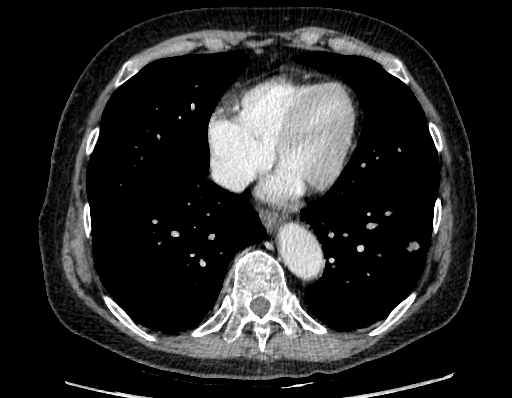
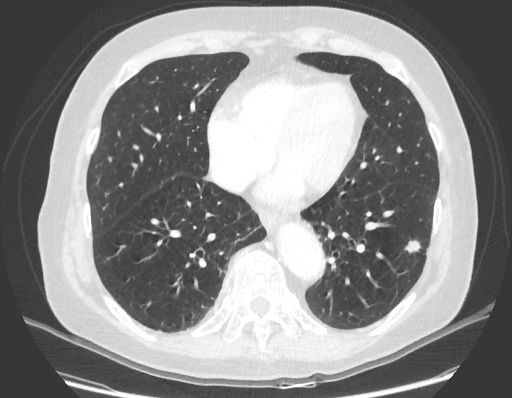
Thoracic CT with intravenous contrast, axial slice, mediastinal window, then lung window.
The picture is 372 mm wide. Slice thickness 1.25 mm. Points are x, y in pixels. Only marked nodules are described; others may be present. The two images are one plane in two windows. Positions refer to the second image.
Solid pulmonary nodule in the left lower lobe, peripheral, about 12 x 10 mm. It is dense throughout, with no ground-glass part. Distance to the pleura is about 4 mm. Position: (413, 246).